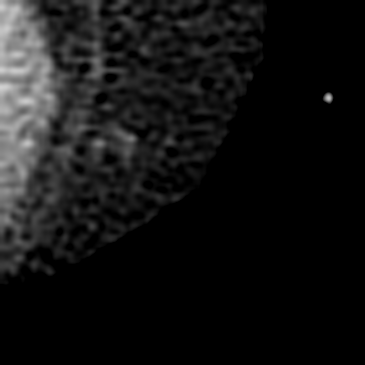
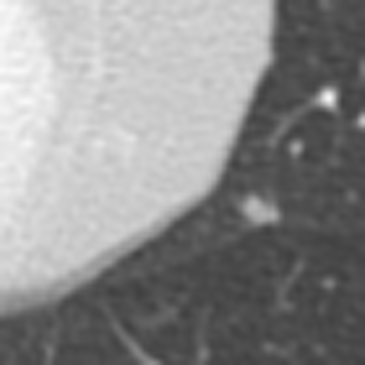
CT of the lungs, targeted axial slice, mediastinal window, then lung window.
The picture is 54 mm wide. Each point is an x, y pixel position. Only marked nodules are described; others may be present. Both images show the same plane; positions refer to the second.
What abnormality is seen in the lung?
There is a subsolid nodule in the lung, measuring about 6 mm.
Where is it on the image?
Location on the image: (260, 213).